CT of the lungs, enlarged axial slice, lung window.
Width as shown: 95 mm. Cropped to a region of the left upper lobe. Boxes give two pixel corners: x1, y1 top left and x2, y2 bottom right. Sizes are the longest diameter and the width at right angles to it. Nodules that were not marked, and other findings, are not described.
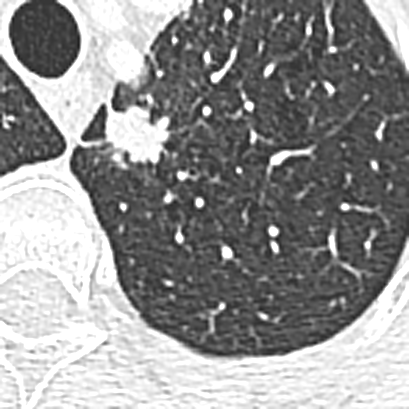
Findings: A solid nodule is seen in the left upper lobe; it measures about 1.5 x 1.1 cm on this slice. Location on the image: x1=106 y1=106 x2=160 y2=163.